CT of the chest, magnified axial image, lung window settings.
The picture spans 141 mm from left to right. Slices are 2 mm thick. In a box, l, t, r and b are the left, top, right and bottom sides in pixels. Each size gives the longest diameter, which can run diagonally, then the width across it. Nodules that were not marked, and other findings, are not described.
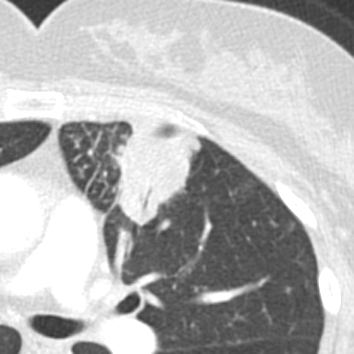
FINDINGS: There is a solid mass in the lung, measuring about 3.9 x 2.7 cm. It is dense throughout, with no ground-glass part. Location on the image: l=120, t=136, r=190, b=224.
Summary: 3.9 cm solid mass in the lung. A lung mass over 3 cm is treated as cancer until proven otherwise and usually needs PET/CT and tissue sampling.